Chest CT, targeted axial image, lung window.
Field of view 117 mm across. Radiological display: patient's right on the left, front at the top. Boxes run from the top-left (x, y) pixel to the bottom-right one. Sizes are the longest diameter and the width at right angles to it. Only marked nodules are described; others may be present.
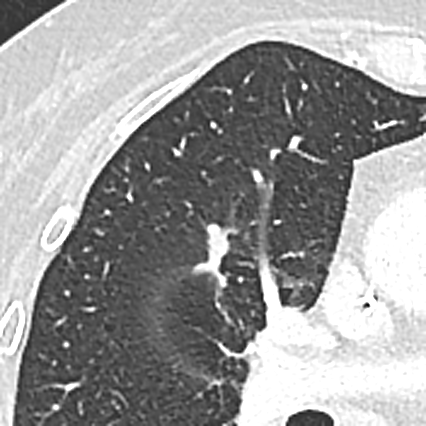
FINDINGS: A solid nodule is seen in the lung; it measures about 0.8 x 0.6 cm on this slice. Location on the image: (206, 230) to (229, 258).